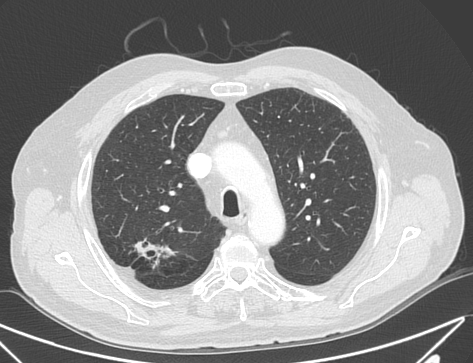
CT of the lungs, contrast-enhanced, series of four axial images, cranial to caudal, lung window.
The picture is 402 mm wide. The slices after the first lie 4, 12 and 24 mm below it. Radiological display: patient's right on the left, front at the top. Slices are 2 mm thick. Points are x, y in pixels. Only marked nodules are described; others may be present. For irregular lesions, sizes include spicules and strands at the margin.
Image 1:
This slice shows a mass of about 36 by 20 mm in the right lung, posteriorly. Location on the image: (162, 252).
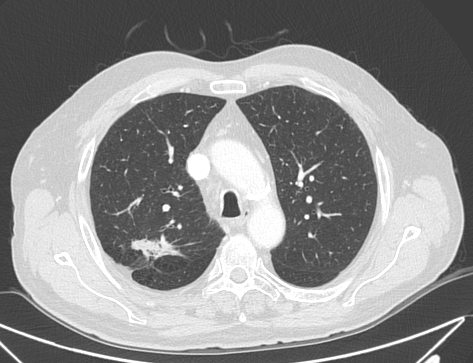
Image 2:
About 48 by 20 mm here. Location on the image: (152, 248).
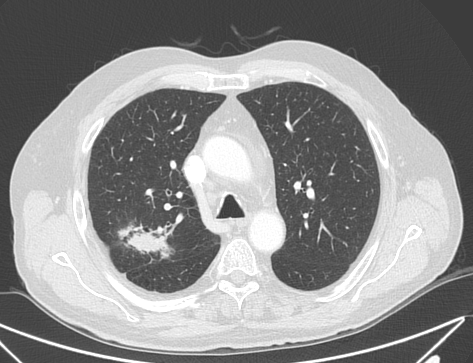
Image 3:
The mass measures about 53 by 22 mm here. It lies at (145, 242).
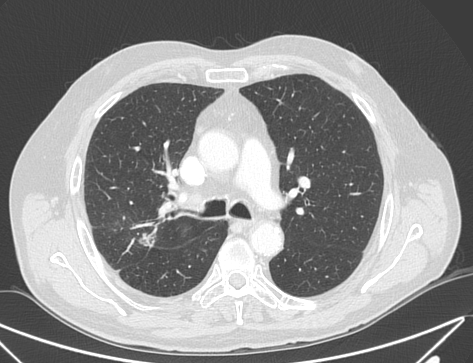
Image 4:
It measures about 16 by 14 mm on this slice. Position: (149, 240).
IMPRESSION: Mass in the right lung, up to 53 mm on these images.